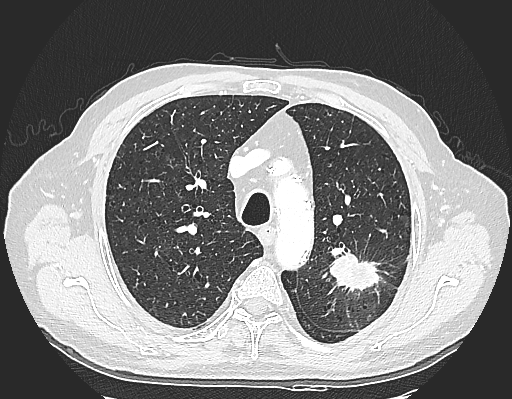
CT of the lungs, whole-chest slice followed by magnified views.
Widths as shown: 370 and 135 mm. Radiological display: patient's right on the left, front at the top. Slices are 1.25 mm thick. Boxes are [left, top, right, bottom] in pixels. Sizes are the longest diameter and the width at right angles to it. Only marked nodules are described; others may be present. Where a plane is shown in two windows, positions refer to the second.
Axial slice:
This slice shows a solid mass of about 37 x 27 mm in the left upper lung. Position: [330, 252, 379, 292].
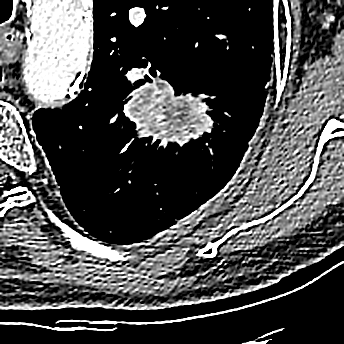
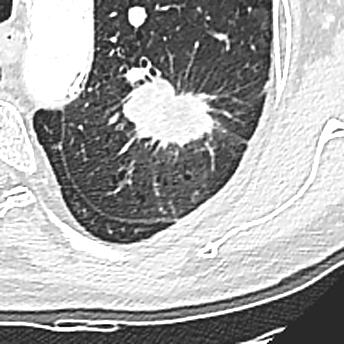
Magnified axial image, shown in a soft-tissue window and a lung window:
This slice shows a solid mass of about 37 x 27 mm in the lung. It is of soft-tissue attenuation, about 100 HU. Position: [123, 76, 214, 150].
Impression: Solid mass in the left upper lung, up to 37 mm on these images.